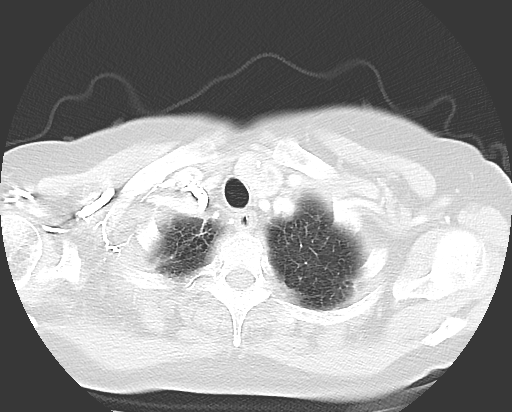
CT of the lungs, contrast-enhanced, four axial slices from top to bottom, lung window.
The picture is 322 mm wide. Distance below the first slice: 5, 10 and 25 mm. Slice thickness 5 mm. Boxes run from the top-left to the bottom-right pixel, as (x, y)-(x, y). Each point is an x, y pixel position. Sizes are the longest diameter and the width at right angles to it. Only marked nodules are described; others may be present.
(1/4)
There is a solid lesion in the right upper lobe, measuring about 4 mm. Position: (206, 218).
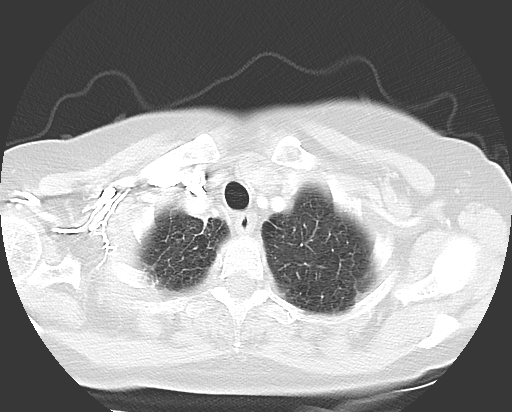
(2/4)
This slice shows a solid lesion of about 6 mm in the right upper lobe. Location on the image: (200, 215)-(209, 223).
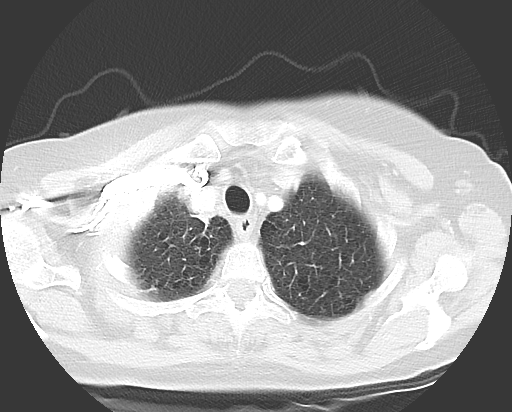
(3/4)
A solid lesion is seen in the right upper lobe; it measures about 7 mm on this slice. Position: (199, 215)-(210, 224).
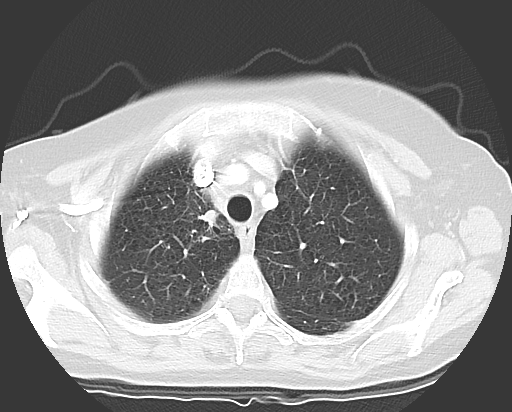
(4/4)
This slice shows a solid lesion of about 10 x 10 mm in the right upper lobe, against the mediastinum or hilum. It is of uniform soft-tissue density and hides the vessels within it. Position: (203, 210)-(218, 225).
IMPRESSION: Solid lesion in the right upper lobe, up to 10 mm on these images.